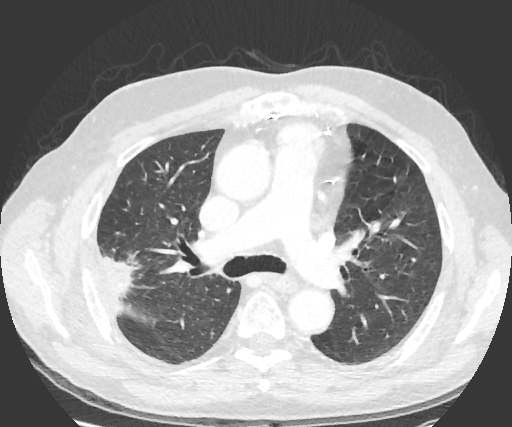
Chest CT with intravenous contrast, axial slice, lung window (level -600, width 1500 HU).
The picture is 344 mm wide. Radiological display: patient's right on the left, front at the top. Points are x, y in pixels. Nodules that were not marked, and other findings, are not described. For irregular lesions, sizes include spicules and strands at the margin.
A solid mass is seen in the right lung, against the costal pleura; it measures about 4.9 x 3.7 cm on this slice. Location on the image: (119, 282).